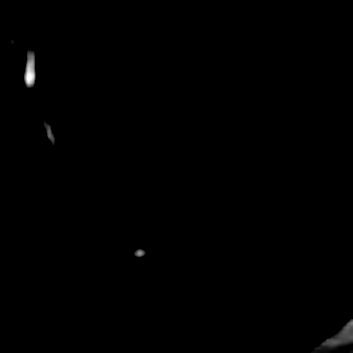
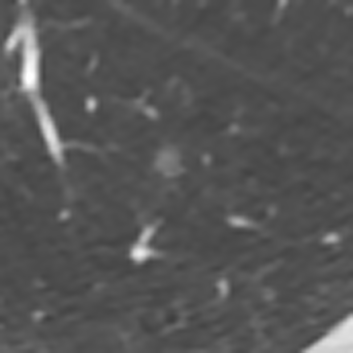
Thoracic CT, targeted axial image, shown in a soft-tissue window and a lung window.
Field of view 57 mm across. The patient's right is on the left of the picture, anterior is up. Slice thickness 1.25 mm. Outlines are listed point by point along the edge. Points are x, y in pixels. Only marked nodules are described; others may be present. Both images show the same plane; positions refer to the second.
FINDINGS: A nodule is seen in the lung, surrounded by aerated lung; it measures about 6 mm on this slice. Its outline runs through (165, 145) (153, 165) (160, 177) (186, 175) (183, 153).
Summary: Nodule in the lung, 6 mm in average diameter.